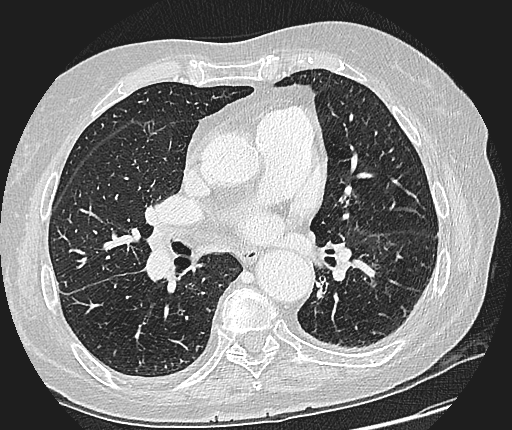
CT of the chest, contrast-enhanced, three axial slices from top to bottom, lung window.
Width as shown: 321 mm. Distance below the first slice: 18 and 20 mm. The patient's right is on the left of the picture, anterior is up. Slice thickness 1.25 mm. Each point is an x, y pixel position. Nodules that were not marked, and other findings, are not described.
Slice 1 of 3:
No marked nodule on this slice.
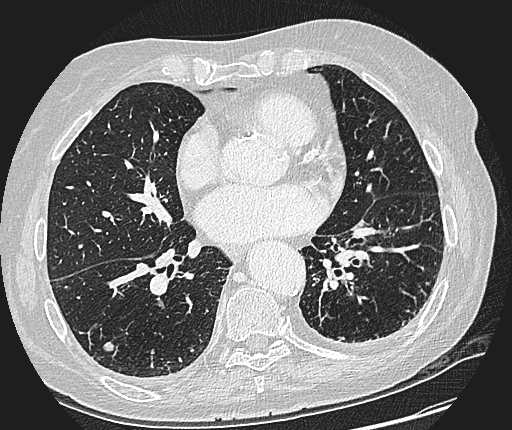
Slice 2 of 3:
This slice shows a solid nodule of about 8 mm in the right lung, posteriorly. Location on the image: (109, 347).
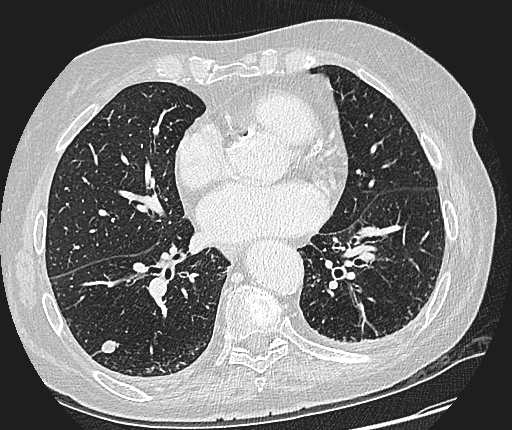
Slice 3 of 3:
The nodule measures about 11 x 8 mm here. It is largest on this slice. It is dense throughout, with no ground-glass part. It lies at (109, 347).
Conclusion: Solid nodule in the right lung, up to 11 mm on these images.